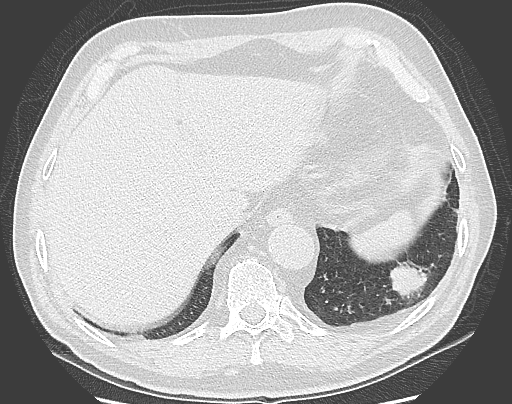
CT of the lungs, transverse slice, lung window (level -600, width 1600 HU).
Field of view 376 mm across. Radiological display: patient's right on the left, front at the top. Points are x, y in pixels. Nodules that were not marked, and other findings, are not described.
Findings: Solid mass in the left lower lobe, about 2.8 x 2.5 cm. Location on the image: (406, 280).